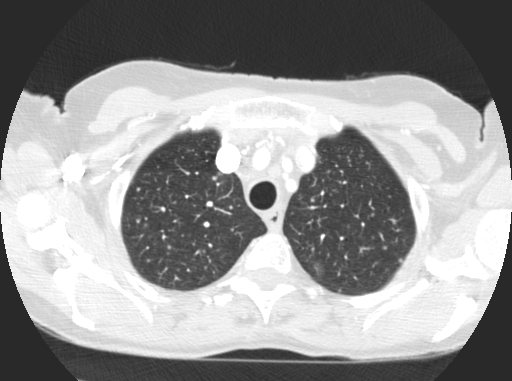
Chest CT, axial slice, lung window.
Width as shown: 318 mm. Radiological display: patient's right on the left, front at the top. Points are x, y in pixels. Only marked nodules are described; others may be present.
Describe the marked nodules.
Two nodules are seen on this slice. (1) Pulmonary nodule, 2 mm, in the right upper lung, close to the pleura, at (138, 189). (2) Pulmonary nodule, 4 mm, in the left upper zone, posterior, abutting the pleura, at (400, 261).